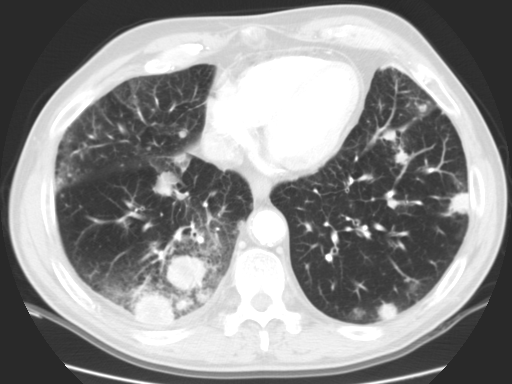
CT of the chest, contrast-enhanced, transverse slice, lung window (level -550, width 1400 HU).
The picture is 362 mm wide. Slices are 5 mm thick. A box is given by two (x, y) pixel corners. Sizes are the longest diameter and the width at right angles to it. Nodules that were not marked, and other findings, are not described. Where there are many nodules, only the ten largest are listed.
- Findings: Numerous pulmonary nodules are seen on this slice. (1) 28 by 19 mm solid lung nodule in the right lower lung, posteriorly, within (135, 293)-(173, 321). (2) 19 by 17 mm lung nodule in the right lower lung, surrounded by aerated lung, within (155, 171)-(176, 197). (3) 13 by 7 mm lung nodule in the lower zone of the right lung, posteriorly, within (177, 298)-(193, 308). (4) 27 by 25 mm solid lung nodule in the right lower zone, posterior, within (169, 257)-(205, 289). (5) 9 mm lung nodule in the lower zone of the right lung, posteriorly, within (197, 291)-(208, 301). (6) Lung nodule, 11 by 9 mm, in the lower zone of the left lung, posteriorly, in contact with the chest wall pleura, within (350, 308)-(363, 321). (7) Lung nodule, 15 by 11 mm, in the lower zone of the left lung, posteriorly, abutting the pleura, within (376, 304)-(396, 318). (8) Lung nodule, 10 by 9 mm, in the lower zone of the left lung, anterior, within (383, 131)-(396, 143). (9) 12 by 9 mm lung nodule in the left lower zone, away from the chest wall, within (395, 147)-(408, 163). (10) 16 by 14 mm lung nodule in the left lower lung, in contact with the chest wall pleura, within (449, 194)-(467, 214).